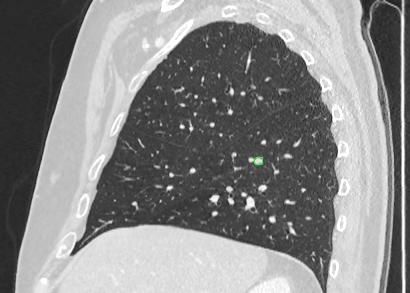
Chest CT, sagittal reconstruction, lung window (level -500, width 1500 HU).
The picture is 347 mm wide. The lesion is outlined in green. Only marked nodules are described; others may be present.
A solid nodule is seen in the mid lung; it measures about 6 mm on this plane. It is of uniform soft-tissue density and hides the vessels within it.